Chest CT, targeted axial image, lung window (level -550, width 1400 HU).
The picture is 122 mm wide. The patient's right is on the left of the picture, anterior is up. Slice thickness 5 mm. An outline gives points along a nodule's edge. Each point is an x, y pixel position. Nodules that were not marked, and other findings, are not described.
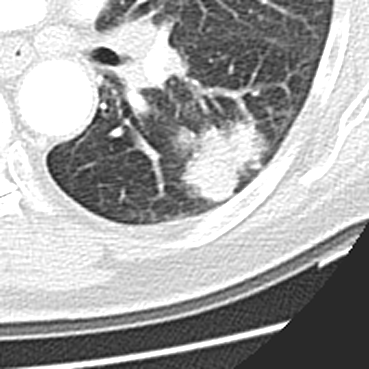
- Findings: Solid mass in the lung, in contact with the chest wall pleura, about 33 x 30 mm.
- Appearance: It is of uniform soft-tissue density and hides the vessels within it.
- Position: (255, 121) (218, 124) (205, 132) (186, 126) (175, 131) (172, 140) (184, 158) (178, 175) (194, 183) (205, 204) (227, 201) (242, 177) (262, 171) (270, 153).